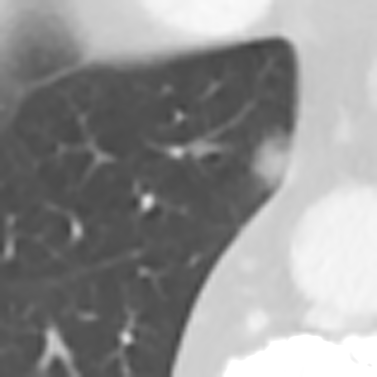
Chest CT, targeted axial image, lung window (level -600, width 1600 HU).
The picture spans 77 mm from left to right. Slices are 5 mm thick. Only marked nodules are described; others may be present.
On this image: An ovoid solid nodule is seen in the lung; it measures about 1.3 x 0.9 cm on this slice.